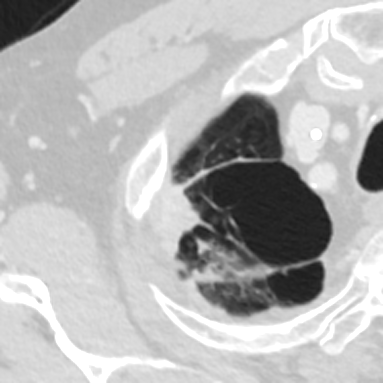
CT of the lungs, series of eight magnified axial images, cranial to caudal, lung window (level -450, width 1500 HU).
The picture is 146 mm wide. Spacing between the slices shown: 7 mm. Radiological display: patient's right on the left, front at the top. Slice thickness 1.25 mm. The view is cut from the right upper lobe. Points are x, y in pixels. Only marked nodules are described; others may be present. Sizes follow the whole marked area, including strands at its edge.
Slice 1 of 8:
There is a solid pulmonary nodule in the right upper lobe, measuring about 3.0 x 1.9 cm.
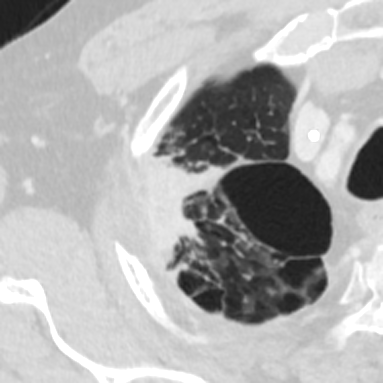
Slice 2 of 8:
This slice shows a solid mass of about 5.5 x 3.5 cm in the right upper lobe.
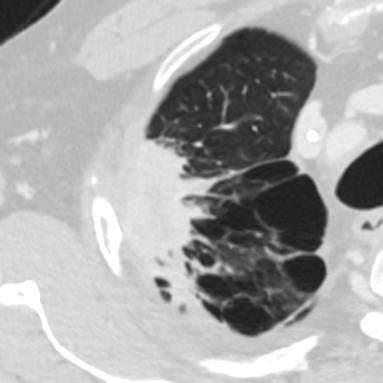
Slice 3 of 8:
A solid mass is seen in the right upper lobe, abutting the pleura; it measures about 7.8 x 4.0 cm on this slice.
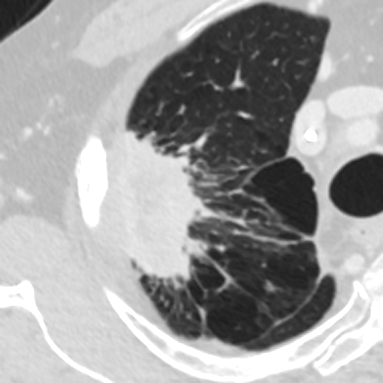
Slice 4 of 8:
There is a lobulated or irregular solid mass in the right upper lobe, in contact with the chest wall pleura, measuring about 6.2 x 3.8 cm.
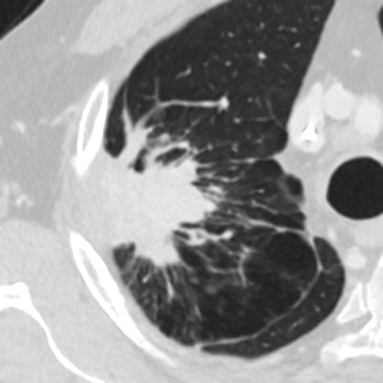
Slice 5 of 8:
There is a solid mass in the right upper lobe, abutting the pleura, measuring about 5.8 x 5.0 cm.
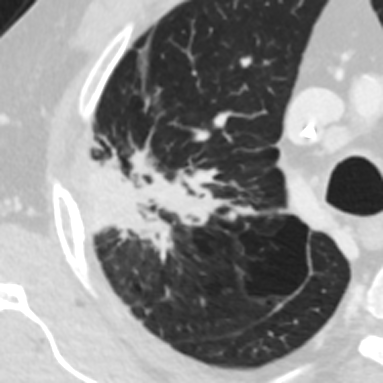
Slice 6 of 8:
Solid mass in the right upper lobe, against the costal pleura, about 5.6 x 3.9 cm.
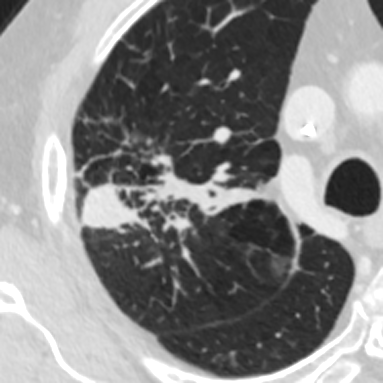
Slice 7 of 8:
This slice shows two pulmonary lesions. (1) Solid pulmonary nodule, 2.7 x 1.8 cm, in the right upper lobe, at (104, 208). (2) 4.6 x 1.8 cm solid mass in the right upper lobe, at (211, 199).
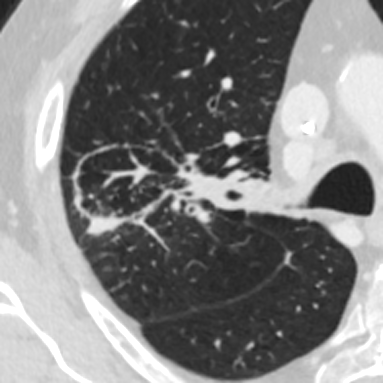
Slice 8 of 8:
Solid mass in the right upper lobe, about 3.5 x 1.5 cm.
Impression: These slices show multiple lesions in the right lung.